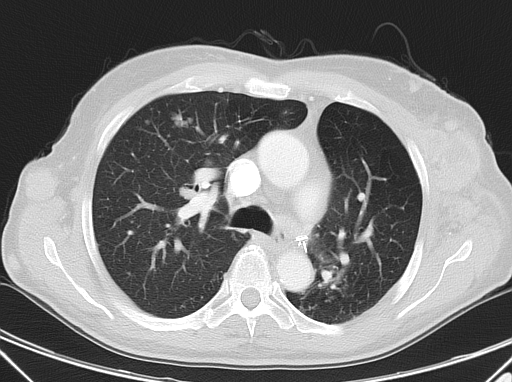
CT of the chest, axial slice, lung window settings.
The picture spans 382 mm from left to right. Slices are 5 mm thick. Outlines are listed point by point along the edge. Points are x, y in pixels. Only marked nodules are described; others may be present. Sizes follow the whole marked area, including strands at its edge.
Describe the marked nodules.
This slice shows at least two nodules. (1) Lung nodule, 4 mm, in the right lung, anteriorly, subpleural, at (147, 121). (2) 16 by 9 mm irregular nodule or cluster of touching nodules in the right lung, anteriorly, outline (171, 118) (178, 126) (182, 126) (192, 122) (192, 119) (187, 118) (186, 120) (182, 120) (179, 114).